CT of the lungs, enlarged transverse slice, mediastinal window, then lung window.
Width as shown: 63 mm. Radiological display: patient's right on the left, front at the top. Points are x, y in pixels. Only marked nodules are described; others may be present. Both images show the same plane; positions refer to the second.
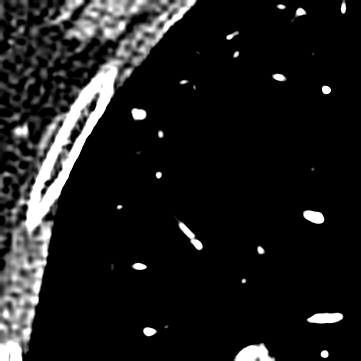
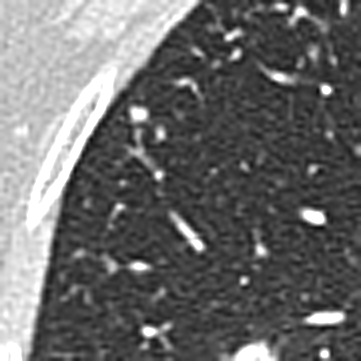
- Findings: Nodule in the lung, subpleural, about 4 mm.
- Appearance: Distance to the pleura is about 3 mm.
- Position: (139, 115).
- Impression: Nodule in the lung, mean diameter 4 mm.